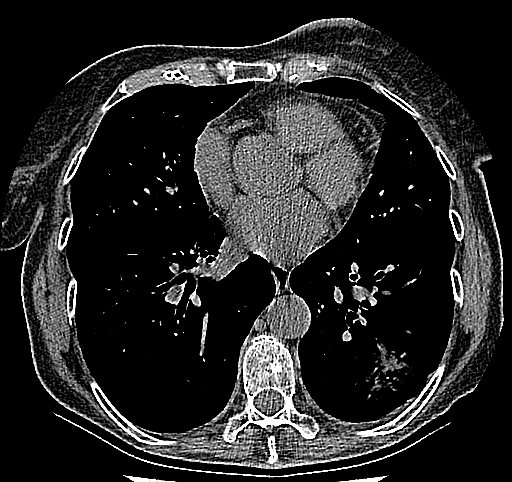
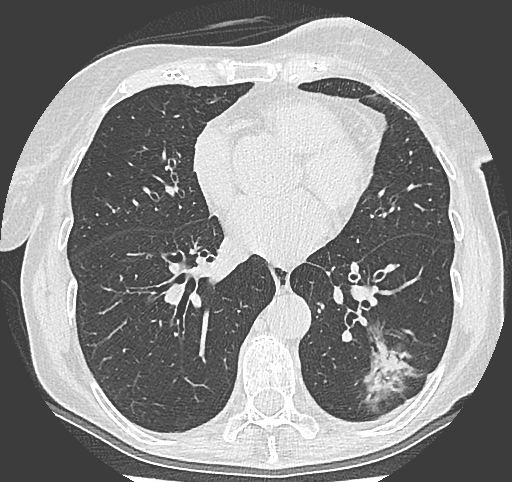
Thoracic CT without contrast, axial slice, mediastinal window, then lung window.
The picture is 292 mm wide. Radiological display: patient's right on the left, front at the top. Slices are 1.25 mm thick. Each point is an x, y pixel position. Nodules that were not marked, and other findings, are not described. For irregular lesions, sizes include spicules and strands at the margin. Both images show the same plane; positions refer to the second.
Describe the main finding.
Lobulated or irregular part-solid mass in the left lung, posterior, subpleural, about 43 x 29 mm.
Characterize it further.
The solid part measures about 30 mm. On the soft-tissue window only the solid part remains visible. Distance to the pleura is about 3 mm.
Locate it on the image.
Position: (389, 372).